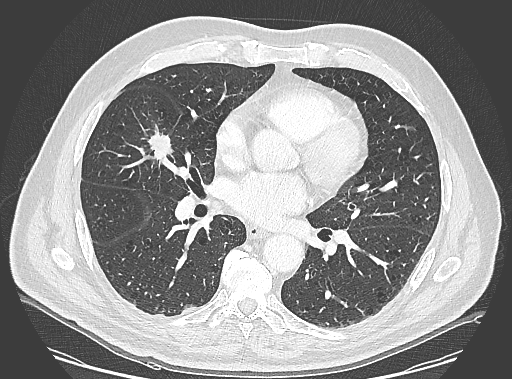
CT of the chest, contrast-enhanced, axial image, lung window (level -600, width 1600 HU).
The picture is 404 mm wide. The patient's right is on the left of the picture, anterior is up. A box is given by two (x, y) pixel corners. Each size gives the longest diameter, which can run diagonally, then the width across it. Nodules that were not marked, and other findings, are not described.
{"findings": "Solid mass in the right lung, about 2.7 x 2.0 cm.", "position": "(148, 126)-(174, 160)."}